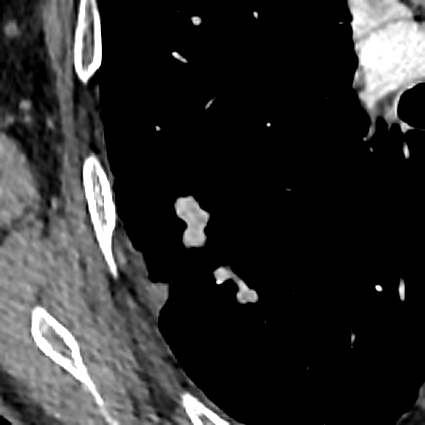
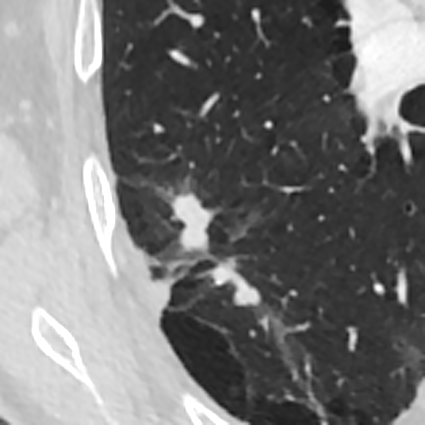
Chest CT, magnified axial slice, shown in a soft-tissue window and a lung window.
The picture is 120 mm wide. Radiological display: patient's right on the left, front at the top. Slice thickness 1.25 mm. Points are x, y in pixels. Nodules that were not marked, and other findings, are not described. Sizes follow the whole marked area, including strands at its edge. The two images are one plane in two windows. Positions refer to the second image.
At least two nodules are seen on this slice. (1) 18 x 12 mm solid nodule, close to the pleura, at (188, 211). (2) 18 x 10 mm cluster of touching nodules or irregular nodule, peripheral, at (247, 297).